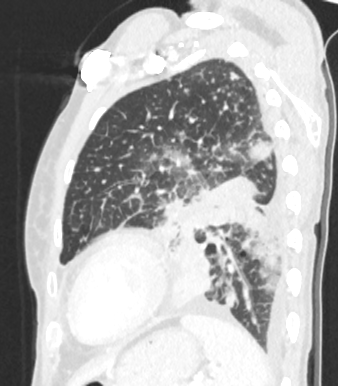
CT of the lungs, contrast-enhanced, sagittal reconstruction, lung window.
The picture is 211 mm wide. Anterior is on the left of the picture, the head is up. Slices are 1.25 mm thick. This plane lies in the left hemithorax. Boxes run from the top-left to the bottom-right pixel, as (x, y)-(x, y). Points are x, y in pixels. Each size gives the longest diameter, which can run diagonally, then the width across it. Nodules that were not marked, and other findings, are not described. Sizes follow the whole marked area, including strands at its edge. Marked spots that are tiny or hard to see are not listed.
At least three lesions are seen on this plane. (1) Lung nodule, 0.3 x 0.3 cm, in the upper zone of the left lung, at (186, 89). (2) Irregular mass or group of merging nodules, 9.1 x 7.9 cm, in the left lung, posterior, within (155, 178)-(282, 300). (3) Lesion, 1.6 x 1.2 cm, in the left lung, posteriorly, within (248, 143)-(272, 160).